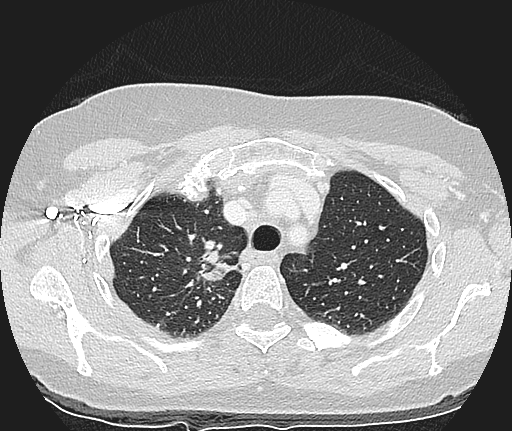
Thoracic CT, transverse slice, lung window.
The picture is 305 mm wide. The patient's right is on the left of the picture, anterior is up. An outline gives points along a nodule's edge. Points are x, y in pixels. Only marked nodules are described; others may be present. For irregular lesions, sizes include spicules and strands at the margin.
- Findings: A solid nodule is seen in the right upper zone; it measures about 18 x 17 mm on this slice.
- Position: (217, 251) (211, 253) (206, 259) (217, 268) (211, 273) (202, 275) (214, 281) (222, 279) (230, 271) (228, 265) (216, 263) (219, 258).